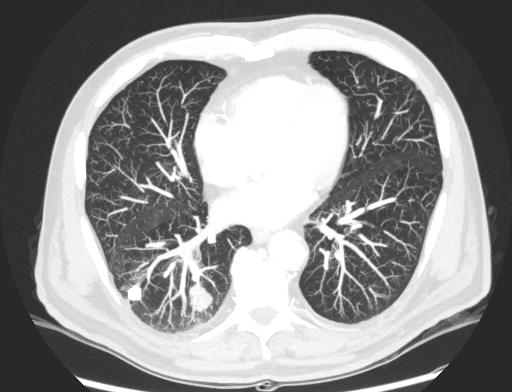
Chest CT, contrast-enhanced, axial MIP over 10 mm, lung window settings.
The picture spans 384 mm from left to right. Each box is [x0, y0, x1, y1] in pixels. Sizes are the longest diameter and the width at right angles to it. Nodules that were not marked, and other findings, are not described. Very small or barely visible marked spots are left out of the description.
This projection shows at least two nodules. (1) Nodule, 14 x 14 mm, in the right lower lobe, posteriorly, within [127, 285, 142, 301]. (2) Solid nodule, 25 x 18 mm, in the right mid lung, posteriorly, within [189, 281, 213, 313].